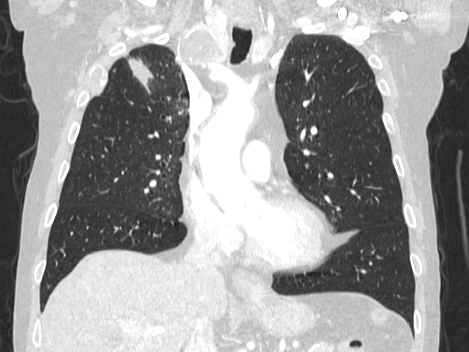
CT of the lungs with intravenous contrast, coronal reconstruction, lung window settings.
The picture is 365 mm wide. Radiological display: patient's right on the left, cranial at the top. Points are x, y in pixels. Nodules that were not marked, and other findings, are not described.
Findings: A solid nodule is seen in the right upper lobe; it measures about 23 x 14 mm on this plane. Position: (142, 72).